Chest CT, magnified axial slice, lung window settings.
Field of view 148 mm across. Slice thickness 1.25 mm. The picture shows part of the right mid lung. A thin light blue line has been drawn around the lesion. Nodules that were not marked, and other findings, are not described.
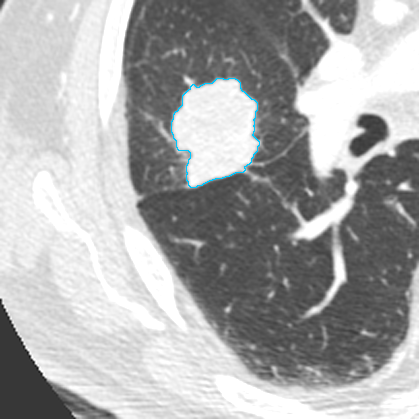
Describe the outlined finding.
This slice shows a solid mass of about 4.0 x 3.1 cm in the right mid zone, surrounded by aerated lung.